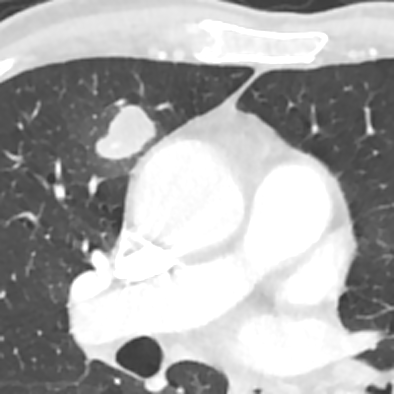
Thoracic CT, five enlarged axial slices from top to bottom, lung window (level -600, width 1600 HU).
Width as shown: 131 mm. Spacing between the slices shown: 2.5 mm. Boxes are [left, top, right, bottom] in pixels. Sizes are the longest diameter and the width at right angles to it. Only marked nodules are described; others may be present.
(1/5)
A solid nodule is seen in the lung, abutting the mediastinal or hilar structures; it measures about 22 by 15 mm on this slice. It is of uniform soft-tissue density and hides the vessels within it. Position: [97, 104, 155, 161].
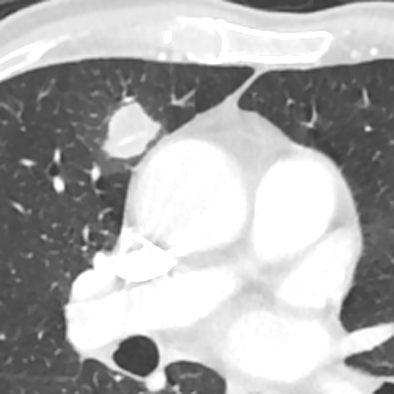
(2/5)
At this level it is about 21 by 18 mm. It lies within [104, 102, 162, 160].
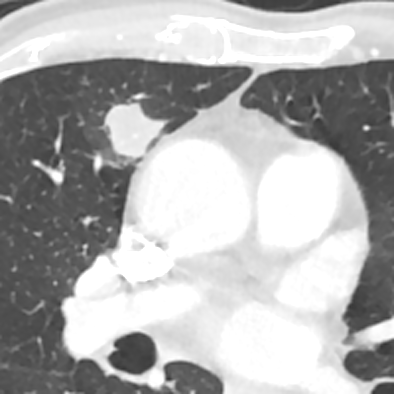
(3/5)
At this level it is about 20 by 19 mm. It lies within [106, 103, 166, 159].
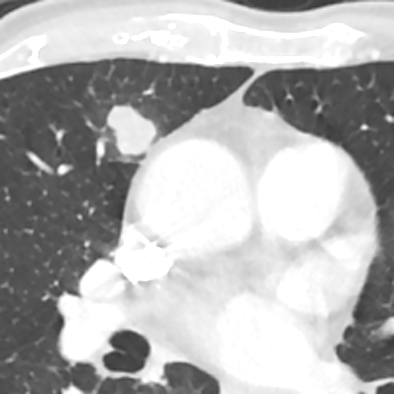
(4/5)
About 19 by 15 mm here. Its bounding box is [108, 104, 159, 157].
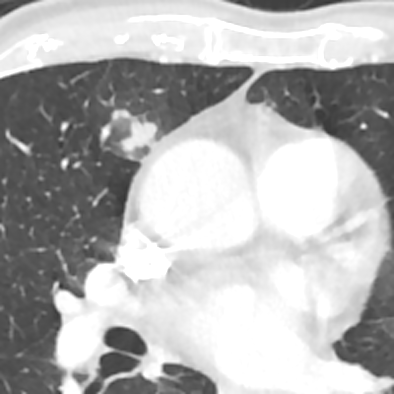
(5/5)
It measures about 16 by 12 mm on this slice. Position: [120, 118, 161, 155].
Summary: Solid nodule in the lung, up to 22 mm on these images.